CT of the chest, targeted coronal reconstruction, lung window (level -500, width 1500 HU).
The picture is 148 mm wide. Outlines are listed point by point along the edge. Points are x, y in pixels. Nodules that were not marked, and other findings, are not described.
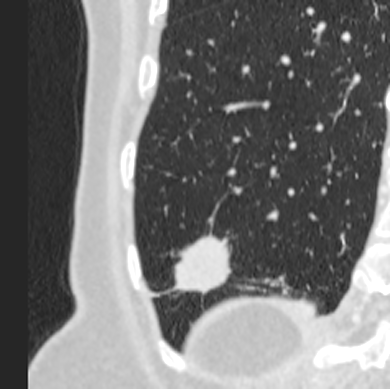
{"findings": "A solid nodule is seen in the lung; it measures about 29 by 21 mm on this plane.", "position": "227,234 224,239 217,237 214,233 208,234 180,249 179,259 174,266 176,291 206,293 224,283 231,271 231,251.", "impression": "Solid nodule in the lung, 29 mm."}